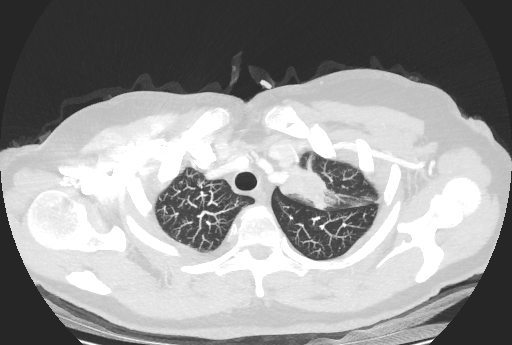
CT of the chest with intravenous contrast, 11 mm axial MIP, lung window (level -500, width 1500 HU).
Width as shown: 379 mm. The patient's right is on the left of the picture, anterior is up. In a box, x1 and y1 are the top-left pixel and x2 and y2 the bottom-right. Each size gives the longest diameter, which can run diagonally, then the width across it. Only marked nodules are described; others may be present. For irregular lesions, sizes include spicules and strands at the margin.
Solid mass in the left lung, about 43 x 27 mm. Location on the image: x1=280 y1=165 x2=326 y2=208.